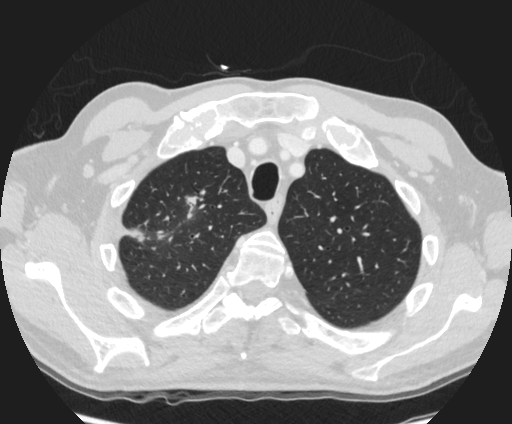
Thoracic CT, axial image through the upper lungs, lung window settings.
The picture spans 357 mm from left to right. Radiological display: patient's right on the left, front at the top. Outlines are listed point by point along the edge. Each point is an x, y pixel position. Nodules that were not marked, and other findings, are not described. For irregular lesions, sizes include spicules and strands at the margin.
This slice shows a solid lesion of about 2.3 x 1.9 cm in the right upper lung. Its outline runs through (121, 216) (117, 226) (117, 246) (118, 247) (119, 239) (125, 235) (129, 235) (139, 240) (143, 240) (144, 236) (140, 231) (128, 230) (123, 225).